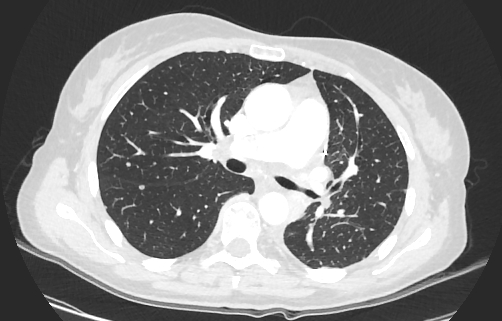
Chest CT, contrast-enhanced, axial image at the level of the middle lung zones, lung window.
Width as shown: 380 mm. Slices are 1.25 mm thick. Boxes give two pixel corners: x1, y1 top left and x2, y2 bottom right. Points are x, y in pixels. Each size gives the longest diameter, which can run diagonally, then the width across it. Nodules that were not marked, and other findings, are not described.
{"findings": "This slice shows three pulmonary nodules. (1) 4 mm nodule in the mid zone of the right lung, surrounded by aerated lung, at (128, 164). (2) 6 mm nodule in the mid zone of the right lung, surrounded by aerated lung, within x1=139 y1=184 x2=145 y2=190. (3) Nodule, 3 mm, in the right mid lung, surrounded by aerated lung, at (154, 164).", "impression": "Multiple pulmonary nodules in the right lung, up to 6 mm here."}